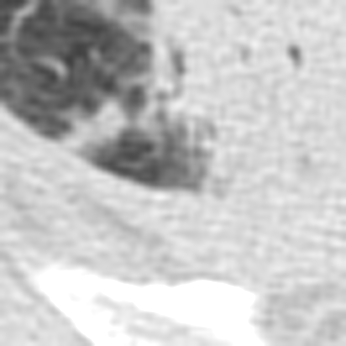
CT of the lungs, targeted transverse slice, lung window (level -500, width 1500 HU).
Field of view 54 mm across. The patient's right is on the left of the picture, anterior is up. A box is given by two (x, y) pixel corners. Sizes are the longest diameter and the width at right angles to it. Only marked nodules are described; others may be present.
Lesion in the lung, about 10 by 7 mm. Location on the image: (74, 100)-(130, 151).